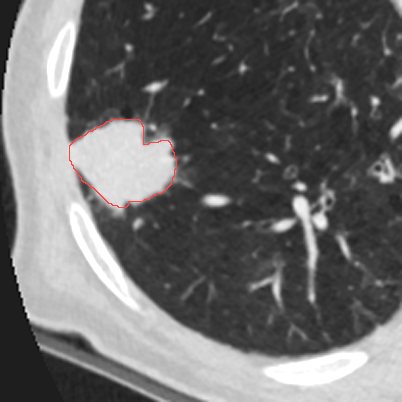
CT of the chest, targeted axial slice, lung window.
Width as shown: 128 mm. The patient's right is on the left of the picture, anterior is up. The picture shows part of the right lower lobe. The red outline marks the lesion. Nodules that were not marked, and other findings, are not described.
There is a solid lung mass in the right lower lobe, abutting the pleura, measuring about 3.4 x 2.8 cm.